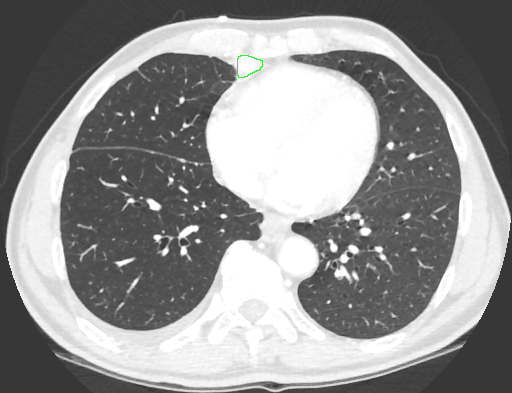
Chest CT with intravenous contrast, transverse slice, lung window.
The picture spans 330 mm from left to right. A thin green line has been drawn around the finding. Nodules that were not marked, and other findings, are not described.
{"findings": "Solid nodule in the lung, anterior, about 18 by 14 mm."}